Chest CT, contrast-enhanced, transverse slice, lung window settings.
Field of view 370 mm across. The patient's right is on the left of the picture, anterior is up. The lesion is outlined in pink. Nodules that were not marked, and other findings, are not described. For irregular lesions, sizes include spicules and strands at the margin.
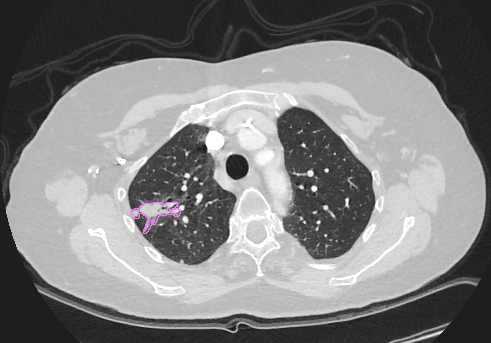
- Findings: This slice shows an irregular mass or group of merging nodules of about 36 by 22 mm in the upper zone of the right lung.